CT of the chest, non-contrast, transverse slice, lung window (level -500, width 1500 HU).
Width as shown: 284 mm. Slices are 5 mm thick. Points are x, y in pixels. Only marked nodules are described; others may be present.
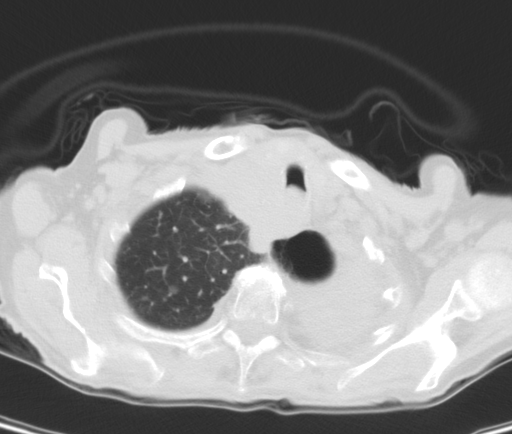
Nodule in the right lung, posteriorly, surrounded by aerated lung, about 7 x 5 mm. Location on the image: (173, 289).